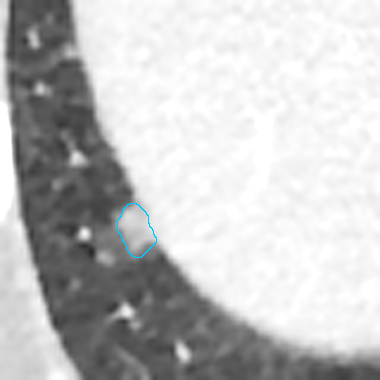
CT of the chest, enlarged transverse slice, lung window.
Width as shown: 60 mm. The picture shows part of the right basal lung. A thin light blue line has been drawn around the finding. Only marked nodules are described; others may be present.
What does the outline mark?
This slice shows an ovoid solid pulmonary nodule of about 8 x 5 mm in the basal zone of the right lung.
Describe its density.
It is of uniform soft-tissue density and hides the vessels within it.